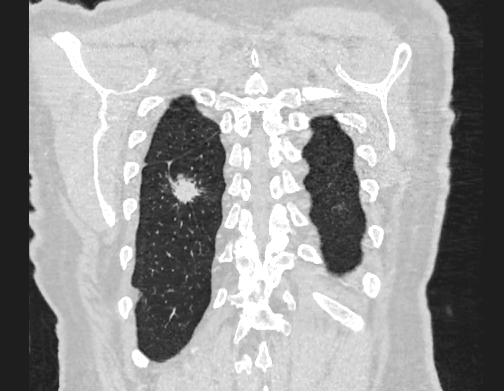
CT of the chest with intravenous contrast, coronal reformat, lung window (level -450, width 1500 HU).
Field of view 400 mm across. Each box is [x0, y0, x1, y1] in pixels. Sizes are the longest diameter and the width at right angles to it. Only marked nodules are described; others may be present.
- Findings: Solid nodule in the right mid lung, about 22 x 19 mm.
- Position: Its bounding box is [173, 177, 198, 201].
- Impression: 22 mm solid nodule in the right mid zone.